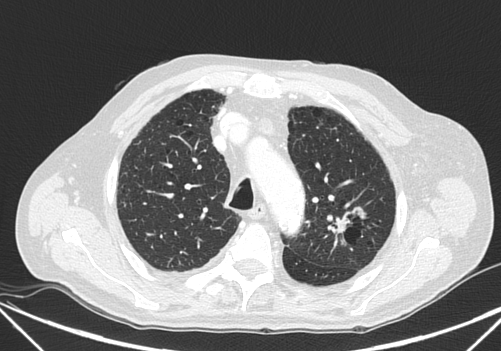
CT of the chest, transverse slice through the upper lungs, lung window settings.
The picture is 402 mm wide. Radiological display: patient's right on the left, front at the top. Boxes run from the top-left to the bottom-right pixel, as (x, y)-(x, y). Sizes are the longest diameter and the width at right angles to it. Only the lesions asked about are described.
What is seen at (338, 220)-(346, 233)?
Solid pulmonary nodule in the left upper zone, surrounded by aerated lung, about 13 x 9 mm. It is dense throughout, with no ground-glass part.